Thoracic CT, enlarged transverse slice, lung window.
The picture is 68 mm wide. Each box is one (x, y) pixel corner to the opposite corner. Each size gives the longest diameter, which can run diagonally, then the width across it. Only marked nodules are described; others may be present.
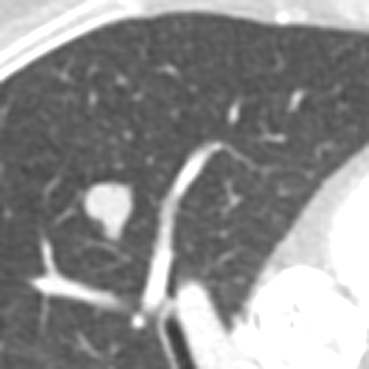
{"findings": "This slice shows a solid nodule of about 1.1 x 0.9 cm in the lung, surrounded by aerated lung.", "appearance": "It is of uniform soft-tissue density and hides the vessels within it.", "position": "(89, 183) to (133, 240).", "impression": "Solid nodule in the lung, 1.1 cm."}